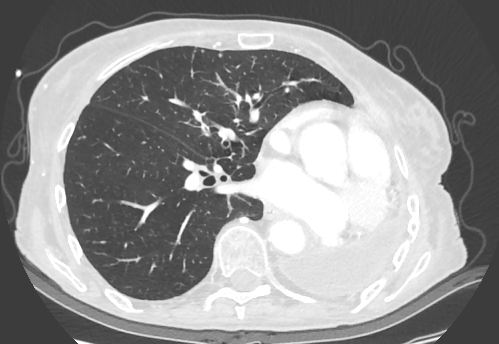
Chest CT, contrast-enhanced, four axial slices from top to bottom, lung window (level -600, width 1600 HU).
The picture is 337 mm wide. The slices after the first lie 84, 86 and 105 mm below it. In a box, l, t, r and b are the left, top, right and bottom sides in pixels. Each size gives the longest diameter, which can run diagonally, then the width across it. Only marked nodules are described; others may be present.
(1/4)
No marked nodule on this slice.
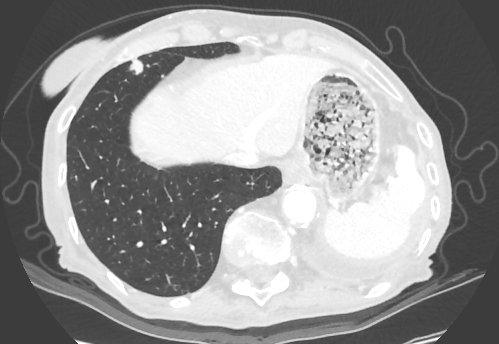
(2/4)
There is a solid nodule in the right lung, anterior, against the costal pleura, measuring about 11 by 9 mm. Position: l=130, t=60, r=142, b=75.
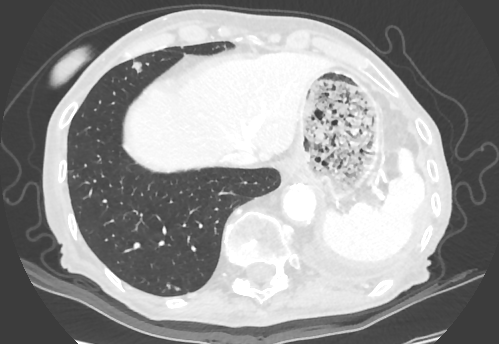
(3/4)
Solid nodule in the right lung, anteriorly, about 8 by 6 mm. It is larger on the slices above. Location on the image: l=133, t=62, r=141, b=72.
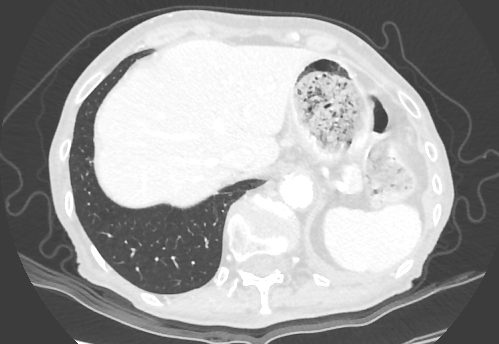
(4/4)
No nodule is recorded at this level.
Summary: Solid nodule in the right lung, up to 11 mm on these images.